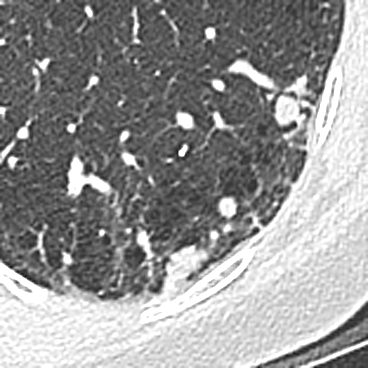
CT of the lungs, six enlarged axial slices from top to bottom, lung window (level -600, width 1500 HU).
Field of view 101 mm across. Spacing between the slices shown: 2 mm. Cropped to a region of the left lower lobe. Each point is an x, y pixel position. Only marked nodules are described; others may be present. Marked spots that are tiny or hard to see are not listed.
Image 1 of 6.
Three nodules are seen on this slice. (1) 16 x 8 mm solid nodule in the left lower lobe, at (185, 263). (2) 6 mm solid nodule in the left lung, at (228, 207). (3) 13 x 8 mm nodule in the left lung, at (289, 111).
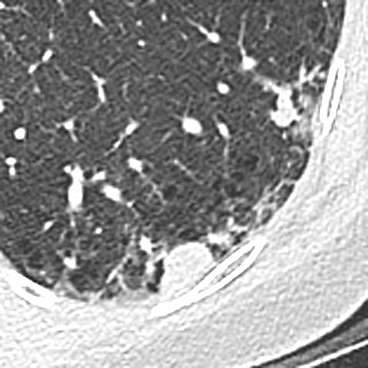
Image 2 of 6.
At least three nodules are seen on this slice. (1) Solid nodule, 26 x 9 mm, in the left lower lobe, at (187, 264). (2) Cluster of touching nodules or irregular nodule, 12 x 8 mm, in the left lung, at (286, 114). (3) Nodule, 5 mm, in the left lung, at (306, 101).
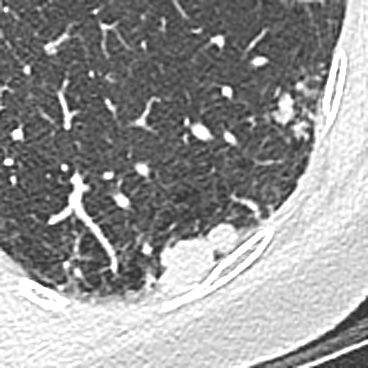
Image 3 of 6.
This slice shows three pulmonary nodules. (1) Solid nodule, 26 x 13 mm, in the left lower lobe, abutting the pleura, at (187, 264). (2) Nodule, 10 x 5 mm, in the left lung, at (287, 109). (3) Nodule, 5 mm, in the left lung, at (303, 129).
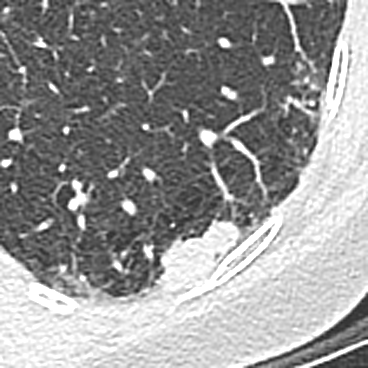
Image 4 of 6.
This slice shows a solid nodule of about 28 x 12 mm in the left lower lobe, abutting the pleura. It is dense throughout, with no ground-glass part.
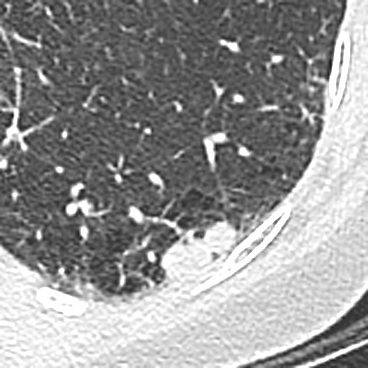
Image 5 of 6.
There is a solid nodule in the left lower lobe, against the costal pleura, measuring about 24 x 11 mm.
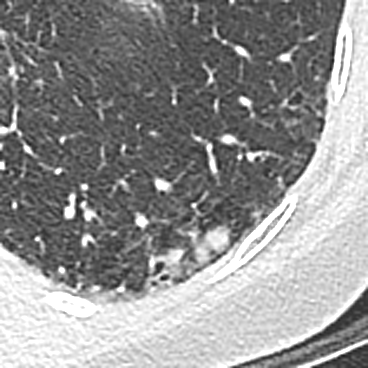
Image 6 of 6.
There is a solid nodule in the left lower lobe, measuring about 12 x 7 mm. This slice passes near its lower edge.
Impression: These slices show multiple nodules in the left lung.